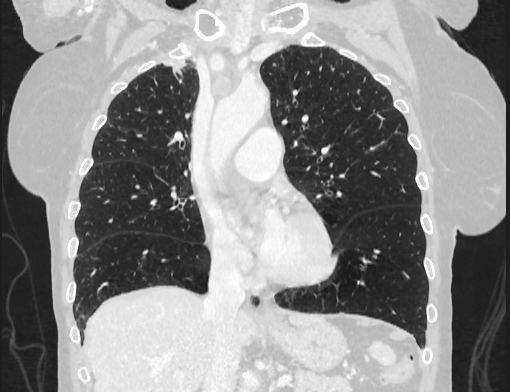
Thoracic CT, coronal reformat, lung window settings.
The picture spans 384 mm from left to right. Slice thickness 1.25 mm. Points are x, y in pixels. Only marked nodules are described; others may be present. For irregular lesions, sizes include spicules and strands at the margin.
This plane shows a lesion of about 1.8 x 1.4 cm in the right upper lobe. It lies at (177, 63).